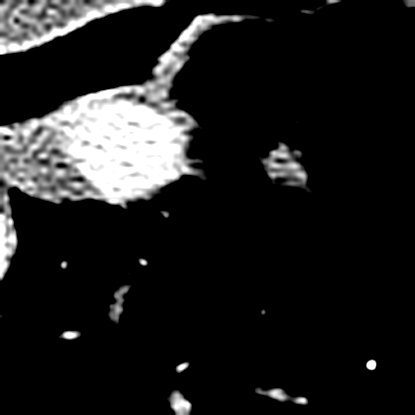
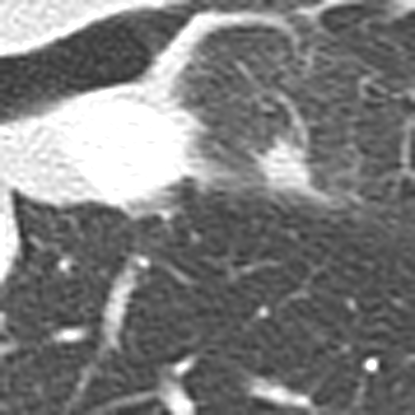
CT of the chest, magnified axial image, shown in a soft-tissue window and a lung window.
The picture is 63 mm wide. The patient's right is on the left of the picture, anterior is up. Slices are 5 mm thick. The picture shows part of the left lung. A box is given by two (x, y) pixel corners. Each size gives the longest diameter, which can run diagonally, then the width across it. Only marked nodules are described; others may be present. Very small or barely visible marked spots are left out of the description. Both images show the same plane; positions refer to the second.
FINDINGS: This slice shows a solid nodule of about 8 mm in the left lung, away from the chest wall. It is of uniform soft-tissue density and hides the vessels within it. Position: (261, 145)-(311, 190).
Conclusion: Solid nodule in the left lung, 8 mm.